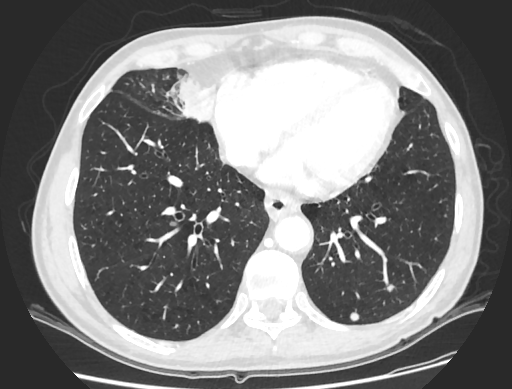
CT of the chest with intravenous contrast, an overview slice, then enlarged views.
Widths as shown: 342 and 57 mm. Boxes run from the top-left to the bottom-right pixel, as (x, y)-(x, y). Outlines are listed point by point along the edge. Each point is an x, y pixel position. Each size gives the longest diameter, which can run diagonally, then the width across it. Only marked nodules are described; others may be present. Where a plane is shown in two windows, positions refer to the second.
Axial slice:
This slice shows three pulmonary lesions. (1) 32 x 28 mm solid lesion in the right lung, anteriorly, within (180, 78)-(215, 121). (2) Nodule, 6 mm, in the left lower lobe, posterior, peripheral, within (351, 314)-(358, 320). (3) 4 mm solid nodule in the left lower lobe, posteriorly, at (390, 288).
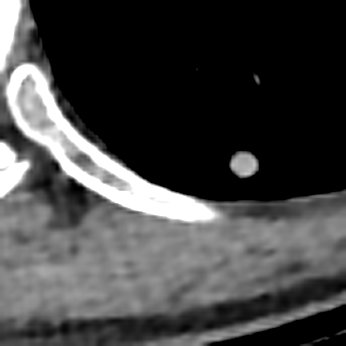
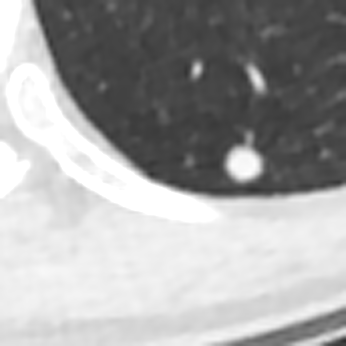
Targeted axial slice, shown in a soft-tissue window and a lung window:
There is a nodule in the left lower lobe, peripheral, measuring about 6 mm. Its outline runs through (239, 153) (230, 162) (230, 175) (256, 179) (260, 154).
IMPRESSION: These slices show multiple lesions in both lungs.